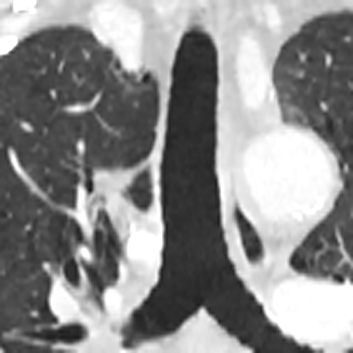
Thoracic CT, targeted coronal reformat, lung window (level -500, width 1500 HU).
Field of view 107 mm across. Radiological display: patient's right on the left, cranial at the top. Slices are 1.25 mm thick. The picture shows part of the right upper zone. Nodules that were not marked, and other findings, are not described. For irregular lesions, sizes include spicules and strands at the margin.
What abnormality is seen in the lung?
This plane shows an irregularly shaped solid nodule of about 21 x 12 mm in the right upper zone.